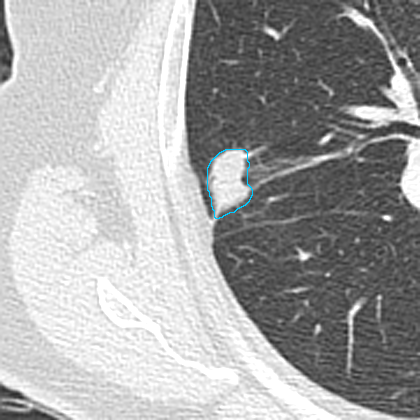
CT of the chest, targeted axial slice, lung window settings.
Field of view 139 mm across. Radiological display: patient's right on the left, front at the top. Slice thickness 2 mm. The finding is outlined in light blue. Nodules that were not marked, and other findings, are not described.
On this image: A solid nodule is seen in the lung, abutting the pleura; it measures about 24 x 16 mm on this slice.